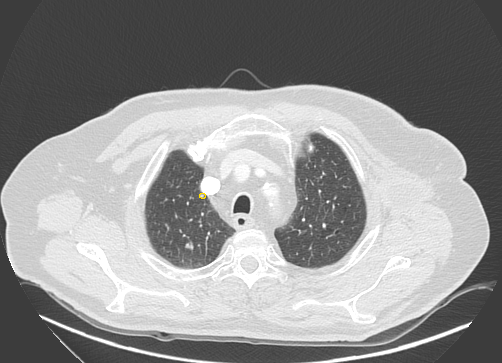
Chest CT, axial image, lung window (level -600, width 1600 HU).
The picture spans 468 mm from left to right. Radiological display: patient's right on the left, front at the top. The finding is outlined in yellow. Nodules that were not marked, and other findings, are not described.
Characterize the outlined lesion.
There is a lung nodule in the upper zone of the right lung, abutting the mediastinal or hilar structures, measuring about 0.4 x 0.4 cm.